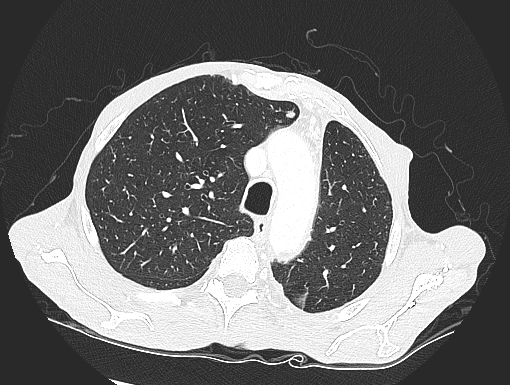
CT of the chest, an overview slice, then enlarged views.
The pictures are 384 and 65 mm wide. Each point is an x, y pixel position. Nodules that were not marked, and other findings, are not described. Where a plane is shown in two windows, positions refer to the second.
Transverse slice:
This slice shows a solid nodule of about 7 mm in the lung, anteriorly, subpleural. Position: (290, 115).
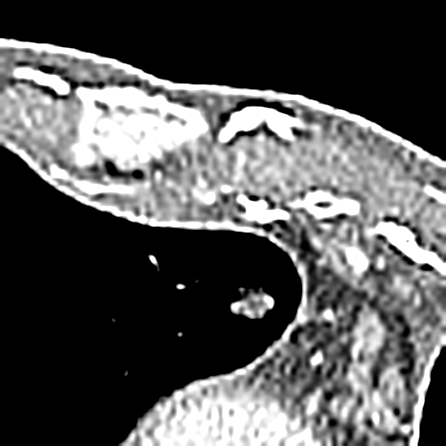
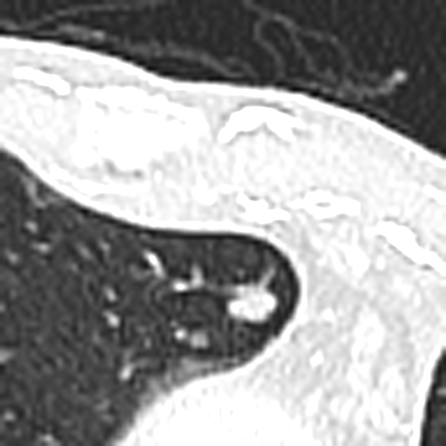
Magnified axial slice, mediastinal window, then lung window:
Solid nodule in the lung, peripheral, about 7 mm. It lies about 4 mm from the chest wall pleura. Position: (254, 308).
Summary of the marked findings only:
Solid nodule in the lung. It is 7 mm at its widest and spans 5 mm craniocaudally.